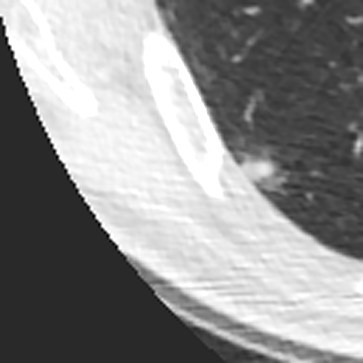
Thoracic CT, four magnified axial slices from top to bottom, lung window settings.
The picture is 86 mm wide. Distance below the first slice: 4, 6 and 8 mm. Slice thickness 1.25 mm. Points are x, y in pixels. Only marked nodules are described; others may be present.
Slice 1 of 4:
This slice shows a solid nodule of about 7 x 5 mm in the lung. Position: (258, 172).
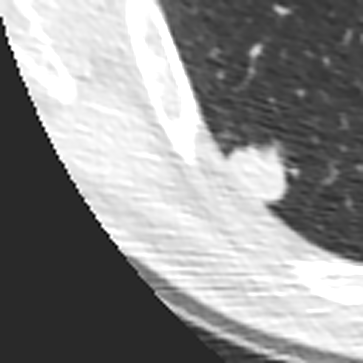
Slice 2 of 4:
There is a solid nodule in the lung, abutting the pleura, measuring about 16 x 11 mm. It is dense throughout, with no ground-glass part.
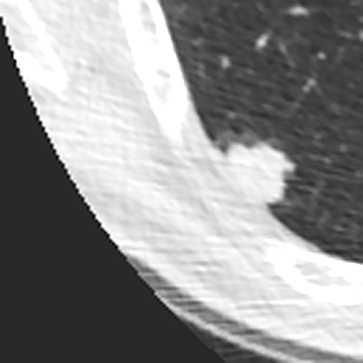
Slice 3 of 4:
Solid nodule in the lung, against the costal pleura, about 17 x 13 mm.
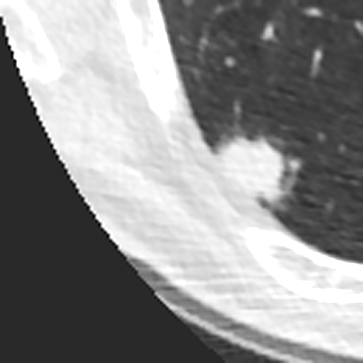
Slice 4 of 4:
Solid nodule in the lung, abutting the pleura, about 18 x 12 mm.
Impression: Solid nodule in the lung, up to 18 mm on these images.